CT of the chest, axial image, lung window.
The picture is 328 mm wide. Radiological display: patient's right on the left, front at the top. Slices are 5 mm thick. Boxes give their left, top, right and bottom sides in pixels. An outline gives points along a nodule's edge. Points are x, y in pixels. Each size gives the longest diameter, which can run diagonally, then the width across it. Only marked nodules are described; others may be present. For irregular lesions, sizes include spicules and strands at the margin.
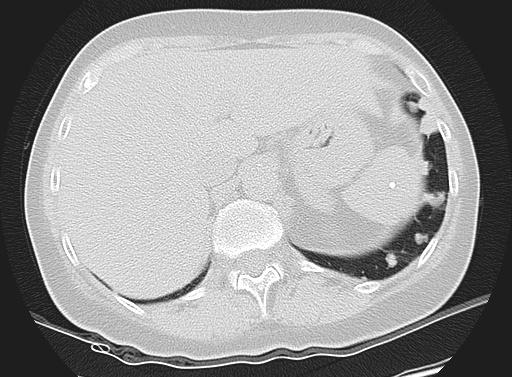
FINDINGS: This slice shows at least four nodules. (1) Pulmonary nodule, 0.4 x 0.2 cm, in the left lower lung, posterior, against the costal pleura, within left=361, top=277, right=367, bottom=279. (2) 2.8 x 1.6 cm irregular nodule or cluster of touching nodules in the left lower zone, anteriorly, against the costal pleura, outline (407, 101) (406, 107) (412, 114) (417, 114) (419, 109) (425, 112) (421, 120) (420, 132) (426, 135) (436, 134) (438, 129) (422, 96) (417, 104). (3) Pulmonary nodule, 1.0 x 0.5 cm, in the left lower zone, within left=425, top=161, right=431, bottom=175. (4) Solid pulmonary nodule, 1.4 x 1.1 cm, in the left lower lobe, posterior, within left=426, top=191, right=445, bottom=208.
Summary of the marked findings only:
Multiple pulmonary nodules in the left lung, up to 2.8 cm here.